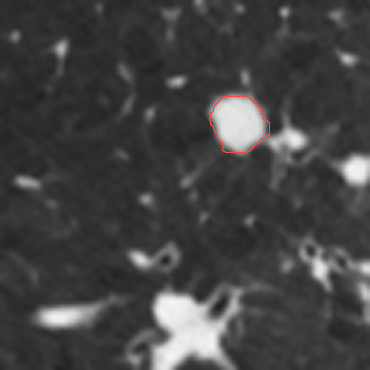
CT of the chest, transverse slice, magnified, lung window.
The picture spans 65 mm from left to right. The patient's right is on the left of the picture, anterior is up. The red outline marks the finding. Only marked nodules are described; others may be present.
- Findings: There is a solid nodule in the lung, surrounded by aerated lung, measuring about 10 x 10 mm.